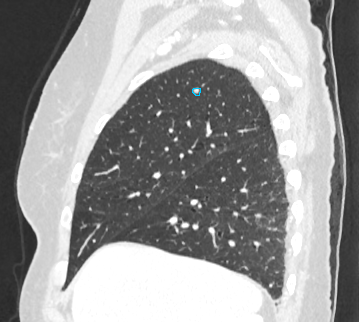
Thoracic CT, sagittal reconstruction, lung window (level -550, width 1400 HU).
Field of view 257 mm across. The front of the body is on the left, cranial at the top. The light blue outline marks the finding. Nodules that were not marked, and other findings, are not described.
Findings: This plane shows a nodule of about 5 mm in the upper lobe.
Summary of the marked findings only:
Nodule in the upper lobe, mean diameter 5 mm.